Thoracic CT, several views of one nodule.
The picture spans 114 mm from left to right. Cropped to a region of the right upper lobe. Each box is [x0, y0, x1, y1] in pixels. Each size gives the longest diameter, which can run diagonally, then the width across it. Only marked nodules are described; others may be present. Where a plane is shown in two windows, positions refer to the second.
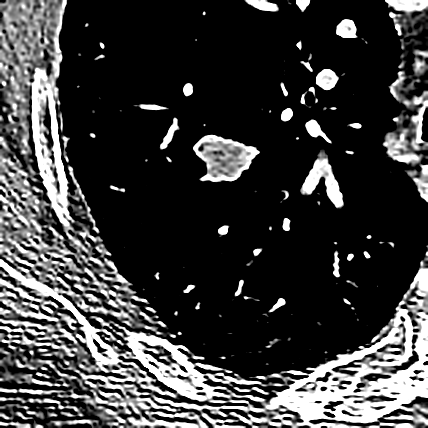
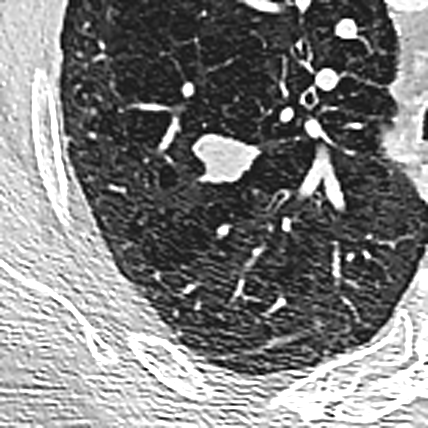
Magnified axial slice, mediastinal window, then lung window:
There is a solid nodule in the right upper lobe, surrounded by aerated lung, measuring about 17 x 15 mm. It is of uniform soft-tissue density and hides the vessels within it. It is of soft-tissue attenuation, about 90 HU. It lies within [195, 135, 259, 186].
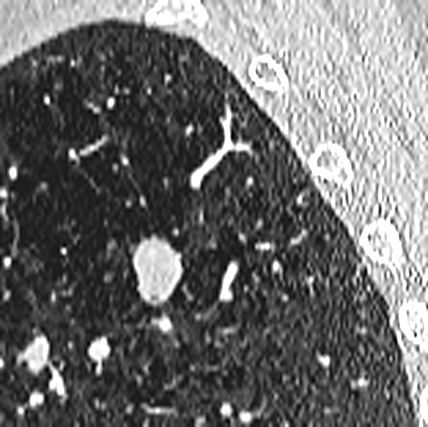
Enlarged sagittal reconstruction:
This plane shows two pulmonary nodules. (1) 10 x 8 mm solid nodule in the right lung, within [23, 343, 49, 374]. (2) Solid nodule, 17 x 16 mm, in the right upper lobe, within [132, 239, 185, 299].
Summary: Two nodules are seen on these slices in the right lung.